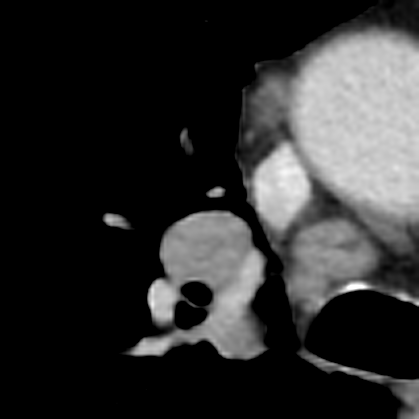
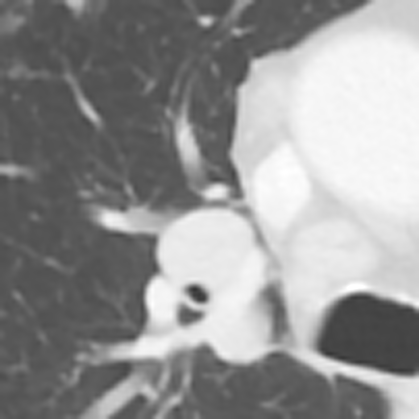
CT of the lungs, targeted transverse slice, shown in a soft-tissue window and a lung window.
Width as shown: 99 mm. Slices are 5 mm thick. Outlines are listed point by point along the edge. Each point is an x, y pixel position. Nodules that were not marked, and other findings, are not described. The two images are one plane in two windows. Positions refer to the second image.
{"findings": "There are two pulmonary nodules on this slice. (1) Nodule, 6 by 4 mm, outline 22,14 5,22 4,29 10,36 19,35 24,25. (2) Solid lesion, 24 by 19 mm, abutting the mediastinal or hilar structures, outline 238,212 205,212 179,225 167,237 158,267 181,281 193,282 205,293 218,293 243,267 252,250 252,230.", "impression": "Two pulmonary nodules, the largest 24 mm on this slice."}